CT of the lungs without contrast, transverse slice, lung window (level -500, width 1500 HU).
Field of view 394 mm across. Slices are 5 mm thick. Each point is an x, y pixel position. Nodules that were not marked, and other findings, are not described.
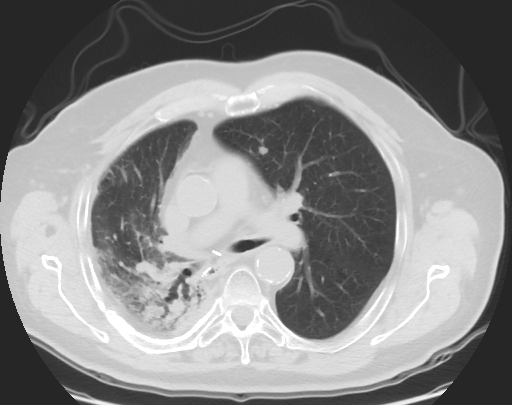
Nodule in the left lung, anterior, away from the chest wall, about 7 mm. Location on the image: (264, 150).